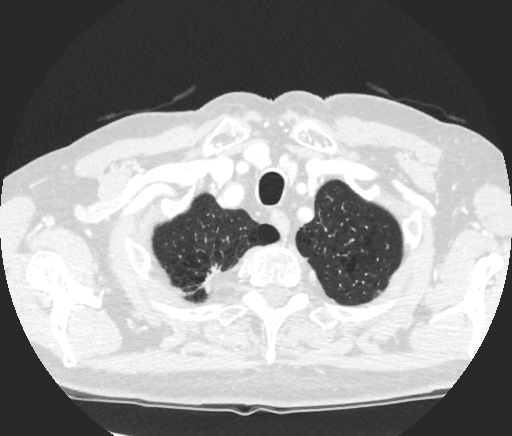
CT of the chest, axial slice, lung window (level -550, width 1400 HU).
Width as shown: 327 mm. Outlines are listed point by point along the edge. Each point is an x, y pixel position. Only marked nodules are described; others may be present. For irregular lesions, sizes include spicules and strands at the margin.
A solid nodule is seen in the right upper lobe, posterior; it measures about 1.8 x 0.8 cm on this slice. Its edge follows 216,267 212,268 213,271 203,283 203,286 206,288 207,293 209,293 212,289 211,281 213,277 220,272 216,269.